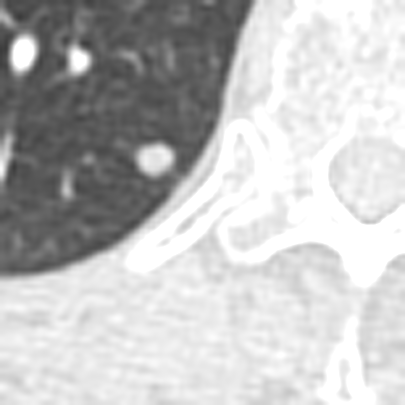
CT of the lungs, axial image, magnified, lung window settings.
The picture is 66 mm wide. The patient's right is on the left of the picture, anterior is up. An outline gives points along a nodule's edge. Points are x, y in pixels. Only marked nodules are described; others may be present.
Findings: This slice shows a nodule of about 7 mm in the lung. Its edge follows (156, 142) (137, 159) (149, 177) (163, 178) (177, 166) (178, 152).
Impression: Nodule in the lung, 6 mm in average diameter.